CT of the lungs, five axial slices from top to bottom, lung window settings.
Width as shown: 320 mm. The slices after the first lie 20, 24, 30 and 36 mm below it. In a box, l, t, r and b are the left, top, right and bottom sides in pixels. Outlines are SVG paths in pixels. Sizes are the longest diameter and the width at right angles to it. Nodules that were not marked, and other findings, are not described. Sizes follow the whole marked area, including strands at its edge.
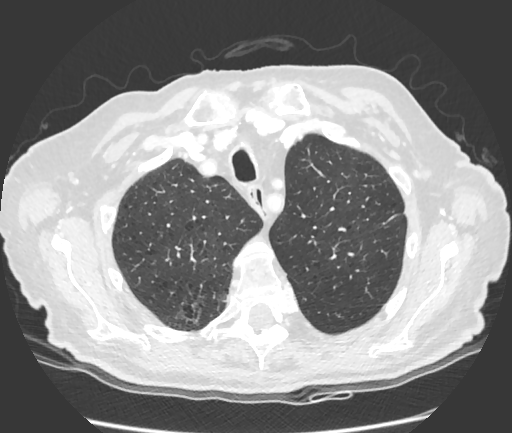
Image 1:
No nodule is marked on this slice.
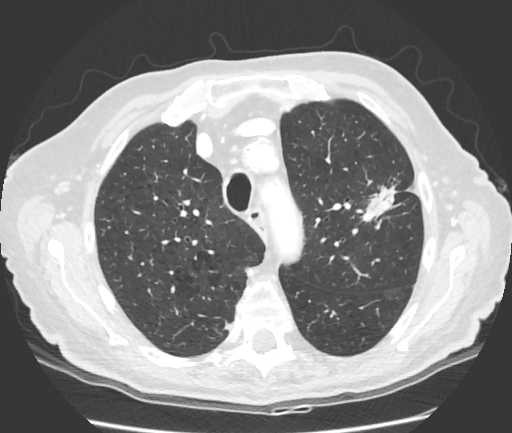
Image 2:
This slice shows an irregular solid nodule of about 28 by 12 mm in the left upper lobe. It is dense throughout, with no ground-glass part. Its bounding box is l=363, t=187, r=394, b=220.
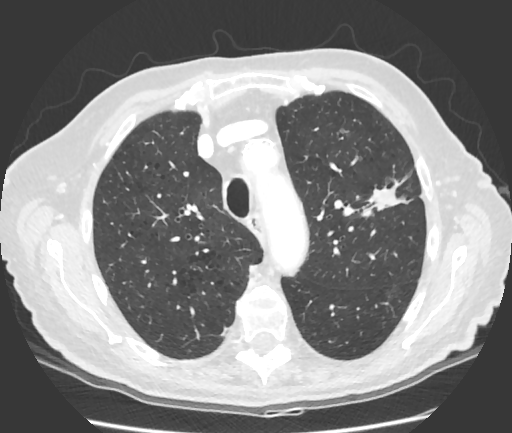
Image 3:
Solid nodule in the left upper lobe, about 22 by 18 mm. Outline: M404 201L394 198V188L398 184L396 182L390 190H375L369 200L371 202L373 200L377 201L374 205L378 209L382 208L386 203L392 205Z.
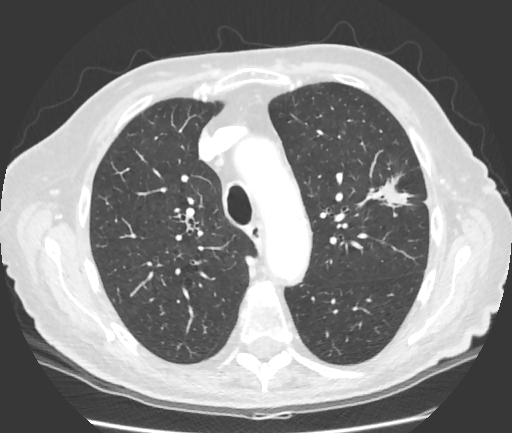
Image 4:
A solid nodule is seen in the left upper lobe; it measures about 18 by 17 mm on this slice. Its bounding box is l=381, t=179, r=408, b=205.
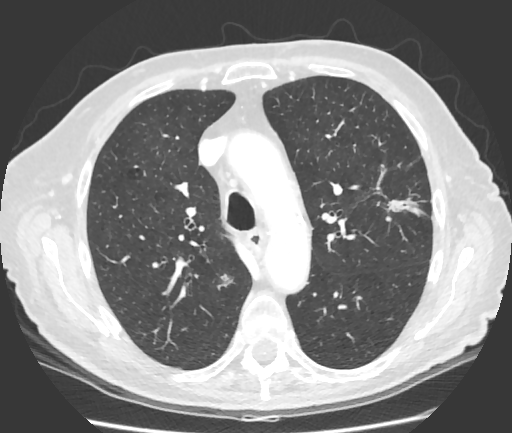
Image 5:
A solid nodule is seen in the left upper lobe; it measures about 12 by 6 mm on this slice. Position: l=389, t=201, r=408, b=210.
IMPRESSION: Solid nodule in the left upper lobe, up to 28 mm on these images.